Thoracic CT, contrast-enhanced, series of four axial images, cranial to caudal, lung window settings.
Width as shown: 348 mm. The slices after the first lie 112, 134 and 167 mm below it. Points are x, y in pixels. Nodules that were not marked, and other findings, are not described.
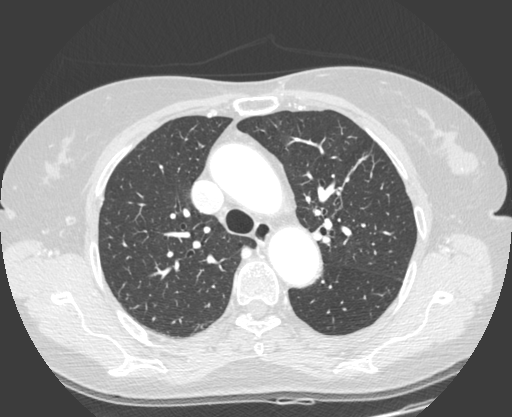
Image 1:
No nodule is marked on this slice.
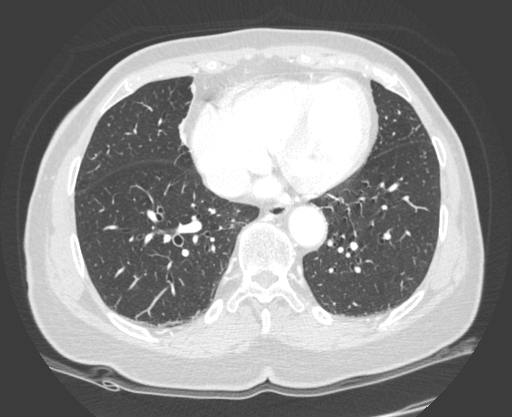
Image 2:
No marked nodule on this slice.
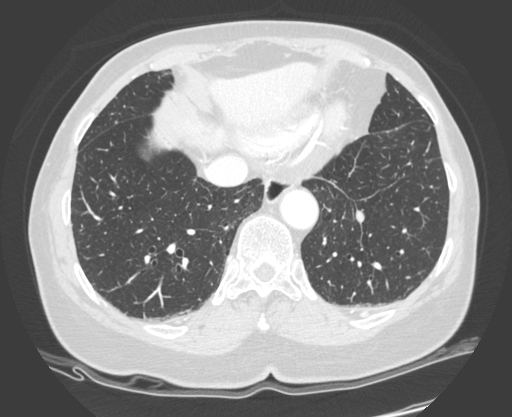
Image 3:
Ovoid solid lung nodule in the left lower lobe, surrounded by aerated lung, about 0.9 x 0.6 cm. It is of uniform soft-tissue density and hides the vessels within it. Position: (360, 215).
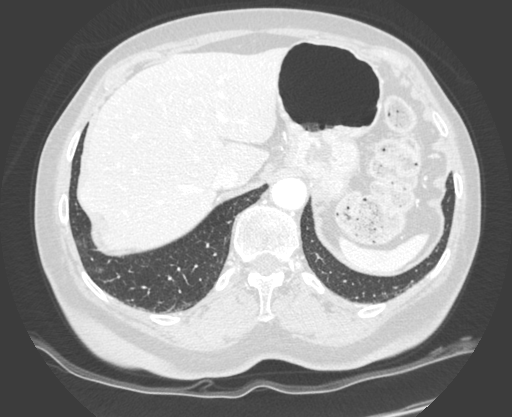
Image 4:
No marked nodule on this slice.
IMPRESSION: Solid lung nodule in the left lower lobe, up to 0.9 cm on these images.